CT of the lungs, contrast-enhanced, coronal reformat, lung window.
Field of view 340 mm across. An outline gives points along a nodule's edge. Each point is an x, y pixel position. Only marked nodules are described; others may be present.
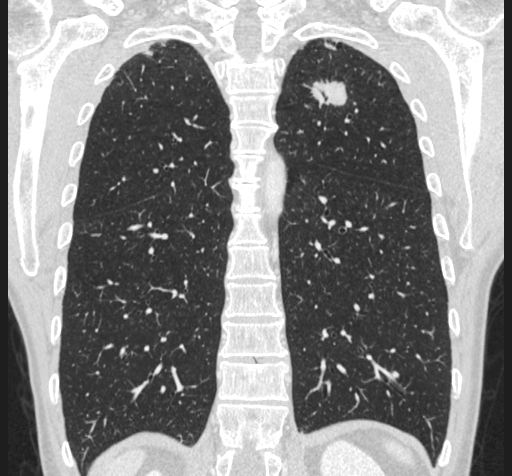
There is a solid pulmonary nodule in the left upper zone, measuring about 24 x 18 mm. Outline: (314, 83) (313, 94) (320, 101) (324, 103) (326, 97) (328, 98) (326, 103) (342, 103) (346, 100) (345, 88) (343, 83).